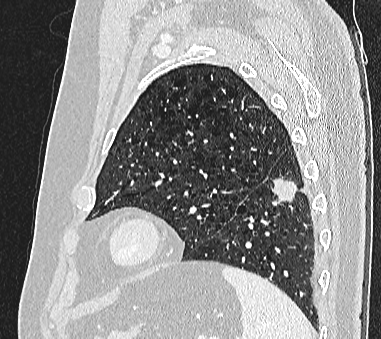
CT of the chest, contrast-enhanced, sagittal reconstruction, lung window settings.
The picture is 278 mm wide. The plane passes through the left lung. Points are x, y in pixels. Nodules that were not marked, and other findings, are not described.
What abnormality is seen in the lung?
Solid lung nodule in the left mid lung, posterior, about 21 by 18 mm.
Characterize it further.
It is dense throughout, with no ground-glass part.
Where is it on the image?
It lies at (286, 190).